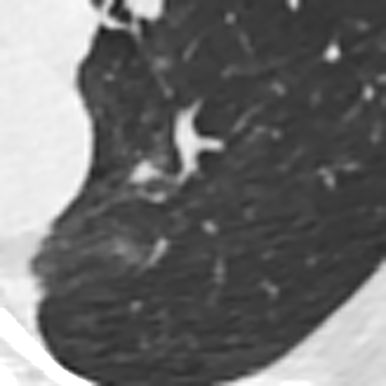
Chest CT, magnified transverse slice, lung window.
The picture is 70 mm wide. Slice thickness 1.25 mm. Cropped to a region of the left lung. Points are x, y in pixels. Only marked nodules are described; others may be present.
FINDINGS: Nodule in the left lung, about 5 mm. Location on the image: (146, 174).